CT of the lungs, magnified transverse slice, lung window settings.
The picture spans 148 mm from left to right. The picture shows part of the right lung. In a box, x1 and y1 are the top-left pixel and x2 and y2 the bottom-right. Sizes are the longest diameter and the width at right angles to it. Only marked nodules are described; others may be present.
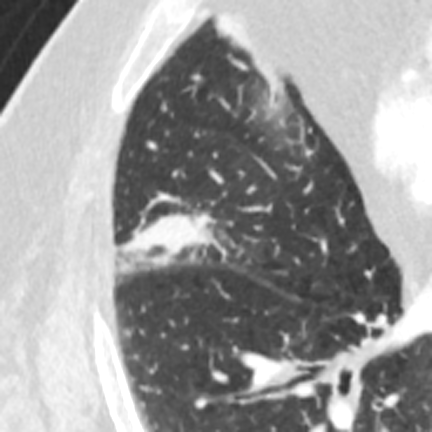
Findings: Solid mass in the right lung, about 28 by 12 mm. Its bounding box is x1=129 y1=218 x2=210 y2=250.